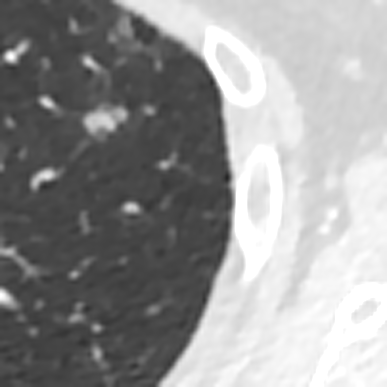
CT of the lungs, transverse slice, magnified, lung window.
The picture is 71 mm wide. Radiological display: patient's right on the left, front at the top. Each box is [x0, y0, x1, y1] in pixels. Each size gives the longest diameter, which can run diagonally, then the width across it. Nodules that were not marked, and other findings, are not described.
FINDINGS: A nodule is seen in the lung; it measures about 0.8 x 0.6 cm on this slice. Position: [85, 103, 129, 135].
IMPRESSION: 0.8 cm nodule in the lung.